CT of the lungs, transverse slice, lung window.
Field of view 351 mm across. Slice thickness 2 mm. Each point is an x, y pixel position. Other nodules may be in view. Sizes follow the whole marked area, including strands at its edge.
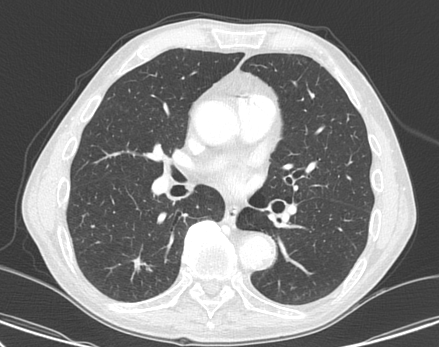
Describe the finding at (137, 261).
Cluster of touching nodules or irregular nodule in the right mid lung, posterior, away from the chest wall, about 1.7 x 1.2 cm.